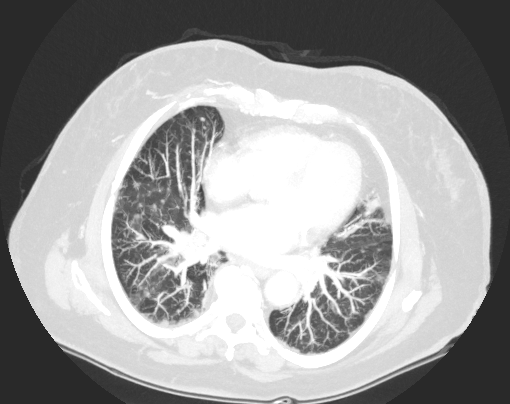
Thoracic CT with intravenous contrast, axial MIP over 12 mm, lung window (level -550, width 1400 HU).
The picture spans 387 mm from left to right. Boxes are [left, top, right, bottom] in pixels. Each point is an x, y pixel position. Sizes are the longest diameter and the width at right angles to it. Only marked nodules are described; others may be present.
- Findings: There are two pulmonary nodules on this projection. (1) Pulmonary nodule, 5 mm, in the right lung, anteriorly, within [200, 117, 206, 122]. (2) Pulmonary nodule, 3 mm, in the right lung, anterior, at (204, 127).
- Impression: Two pulmonary nodules in the right lung, the largest 5 mm on this projection.